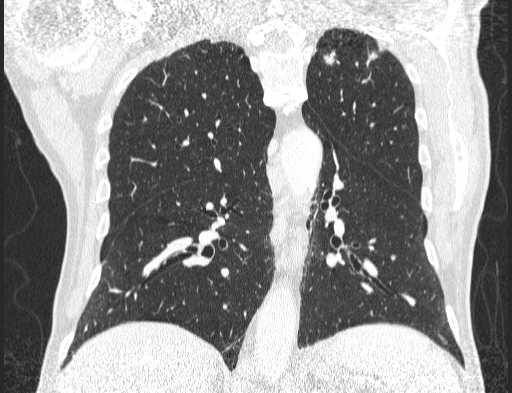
CT of the chest with intravenous contrast, coronal reformat, lung window settings.
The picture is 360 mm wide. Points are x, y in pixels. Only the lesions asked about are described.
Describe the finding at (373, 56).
Solid nodule in the left lung, about 10 by 5 mm.
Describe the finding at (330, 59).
Solid nodule in the left lung, about 9 mm.